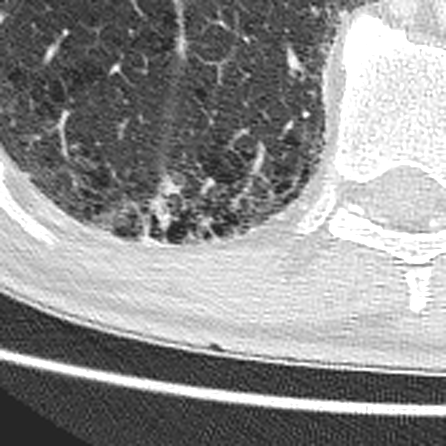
CT of the lungs, magnified axial slice, lung window.
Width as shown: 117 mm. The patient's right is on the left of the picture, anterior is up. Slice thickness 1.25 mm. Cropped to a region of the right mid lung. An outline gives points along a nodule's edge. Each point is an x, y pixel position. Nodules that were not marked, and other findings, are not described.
Description: There is a solid nodule in the mid zone of the right lung, measuring about 13 by 9 mm. Its outline runs through (160, 180) (148, 194) (148, 205) (153, 218) (160, 225) (170, 227) (179, 221) (179, 216) (168, 198) (178, 191).